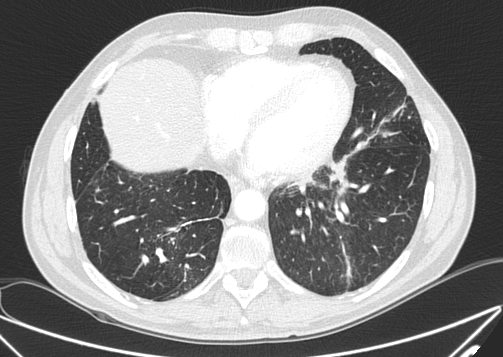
Chest CT, contrast-enhanced, axial image, lung window (level -550, width 1400 HU).
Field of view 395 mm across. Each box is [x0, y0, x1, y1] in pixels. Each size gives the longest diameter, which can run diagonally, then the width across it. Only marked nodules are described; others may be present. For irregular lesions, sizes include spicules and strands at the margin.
Solid mass in the left lower lung, about 32 by 17 mm. Its bounding box is [330, 156, 348, 195].